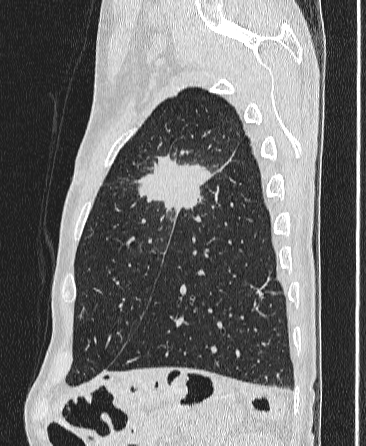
Thoracic CT, sagittal reformat, lung window.
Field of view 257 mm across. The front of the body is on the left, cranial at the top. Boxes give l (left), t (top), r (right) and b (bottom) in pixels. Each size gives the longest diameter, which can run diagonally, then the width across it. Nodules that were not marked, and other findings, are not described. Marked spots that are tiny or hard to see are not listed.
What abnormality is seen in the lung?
This plane shows a lobulated or irregular solid mass of about 5.4 x 4.2 cm in the lung.
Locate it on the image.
Position: l=137, t=155, r=212, b=210.